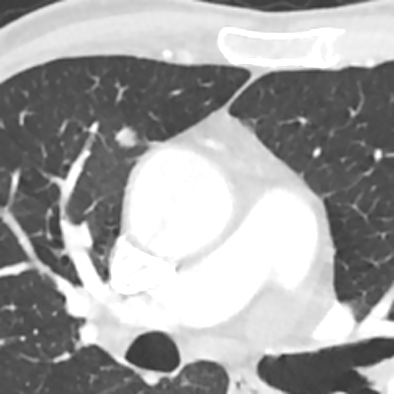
CT of the chest, series of four magnified axial images, cranial to caudal, lung window.
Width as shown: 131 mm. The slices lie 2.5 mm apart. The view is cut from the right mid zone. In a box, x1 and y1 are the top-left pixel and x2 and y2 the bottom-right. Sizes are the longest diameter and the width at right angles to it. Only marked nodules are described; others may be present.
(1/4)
A solid nodule is seen in the right mid zone; it measures about 0.8 x 0.8 cm on this slice. It lies within x1=116 y1=127 x2=139 y2=149.
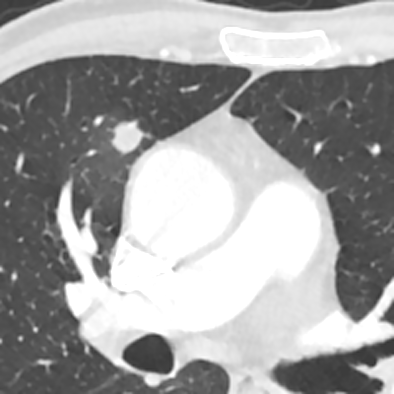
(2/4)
It measures about 1.2 x 1.0 cm on this slice. Location on the image: x1=113 y1=120 x2=145 y2=154.
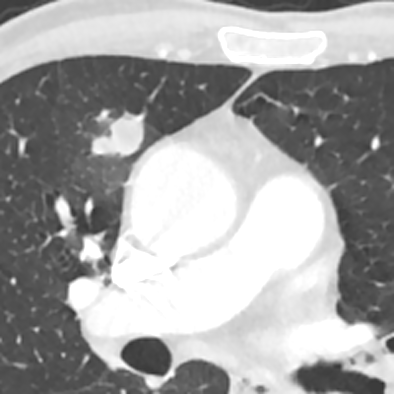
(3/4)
The nodule measures about 2.1 x 1.3 cm here. It is dense throughout, with no ground-glass part. Location on the image: x1=93 y1=114 x2=145 y2=159.
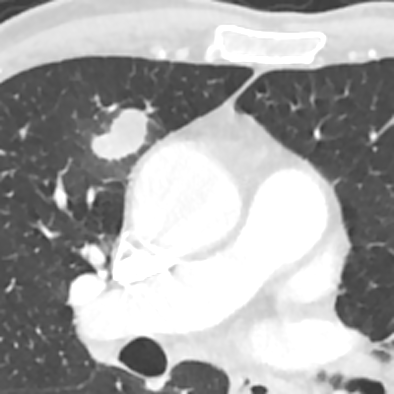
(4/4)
At this level it is about 2.3 x 1.5 cm. Location on the image: x1=91 y1=108 x2=149 y2=163.
Impression: Solid nodule in the right mid zone, up to 2.3 cm on these images.